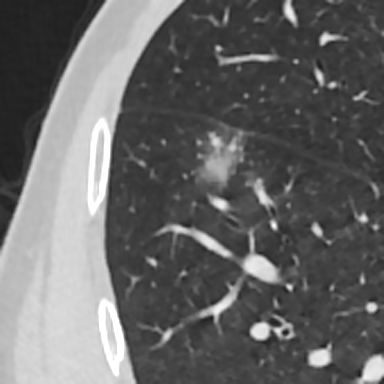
CT of the lungs, six enlarged axial slices from top to bottom, lung window settings.
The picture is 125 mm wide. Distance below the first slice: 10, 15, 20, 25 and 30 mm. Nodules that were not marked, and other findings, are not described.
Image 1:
This slice shows a solid mass of about 19 by 15 mm in the lung. This slice passes near its upper edge.
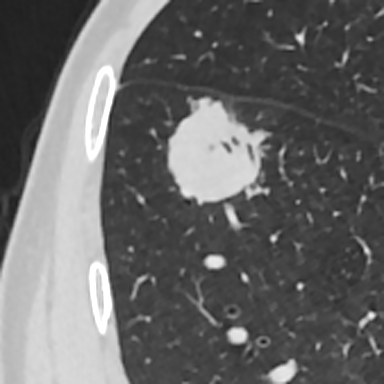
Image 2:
The mass measures about 36 by 33 mm here.
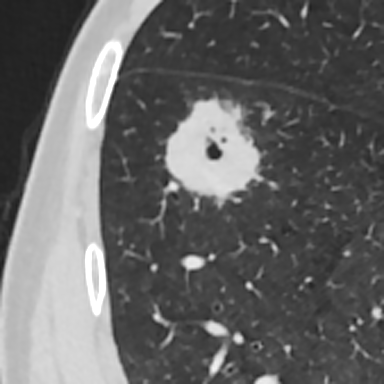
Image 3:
It measures about 36 by 31 mm on this slice.
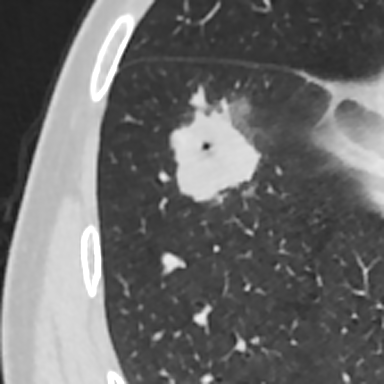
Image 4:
At this level it is about 38 by 32 mm.
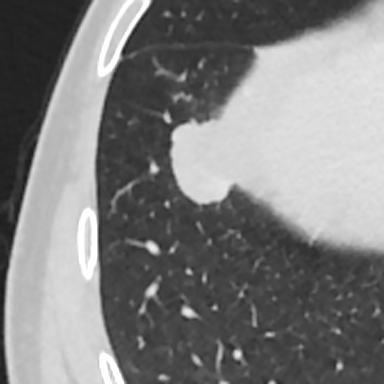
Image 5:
The mass measures about 29 by 20 mm here.
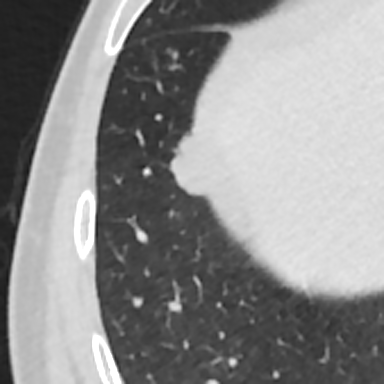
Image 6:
The mass measures about 21 by 12 mm here. It is larger on the slices above.
IMPRESSION: Solid mass in the lung, up to 38 mm on these images. A lung mass over 3 cm is treated as cancer until proven otherwise and usually needs PET/CT and tissue sampling.